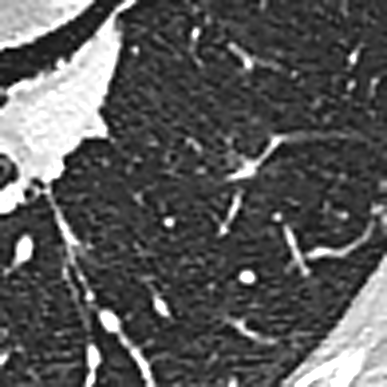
CT of the lungs, targeted axial image, lung window.
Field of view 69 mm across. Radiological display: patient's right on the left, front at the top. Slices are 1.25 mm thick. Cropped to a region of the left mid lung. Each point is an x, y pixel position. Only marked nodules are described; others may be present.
- Findings: Solid nodule in the left mid zone, about 6 by 3 mm. This slice passes near its lower edge.
- Position: It lies at (254, 168).